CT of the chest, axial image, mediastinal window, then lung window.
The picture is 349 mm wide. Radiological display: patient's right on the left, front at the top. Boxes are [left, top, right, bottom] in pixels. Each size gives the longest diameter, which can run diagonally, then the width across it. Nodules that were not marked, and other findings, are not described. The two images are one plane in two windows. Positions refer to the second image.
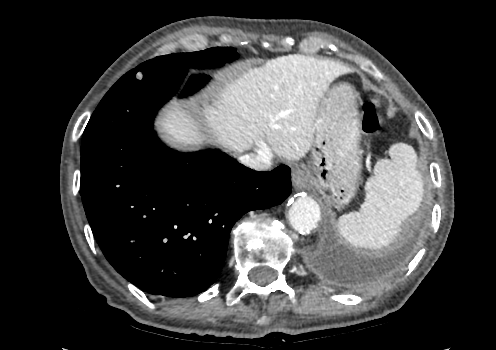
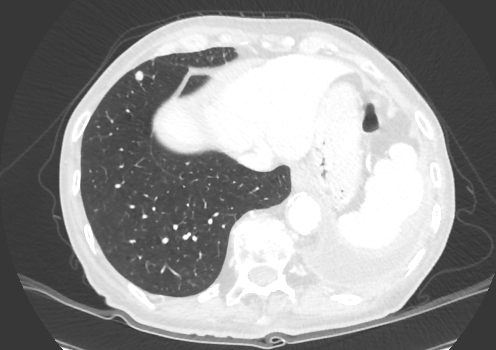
- Findings: There is a solid lung nodule in the right lung, anterior, close to the pleura, measuring about 7 x 5 mm.
- Appearance: It is dense throughout, with no ground-glass part.
- Position: [136, 71, 143, 80].